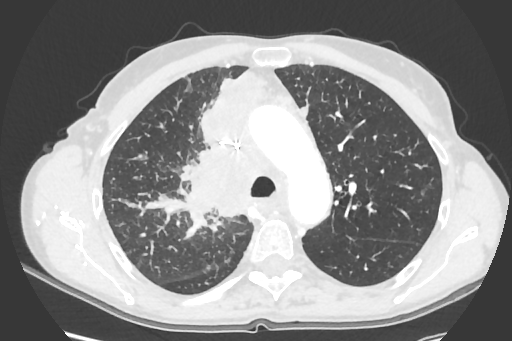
CT of the lungs with intravenous contrast, axial slice at the level of the upper lung zones, lung window.
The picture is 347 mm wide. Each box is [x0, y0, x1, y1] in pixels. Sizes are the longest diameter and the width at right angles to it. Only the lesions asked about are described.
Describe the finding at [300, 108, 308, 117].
Nodule in the left upper zone, anterior, against the mediastinum or hilum, about 0.6 x 0.6 cm.